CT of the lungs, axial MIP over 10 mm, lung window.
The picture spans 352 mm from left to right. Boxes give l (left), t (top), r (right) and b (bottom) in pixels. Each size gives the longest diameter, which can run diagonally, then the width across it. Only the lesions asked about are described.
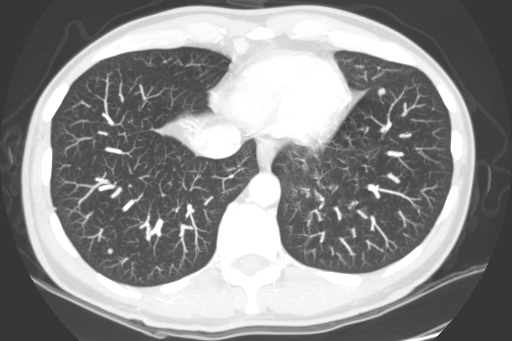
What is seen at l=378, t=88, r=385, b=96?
Nodule in the lower zone of the left lung, anteriorly, about 6 mm.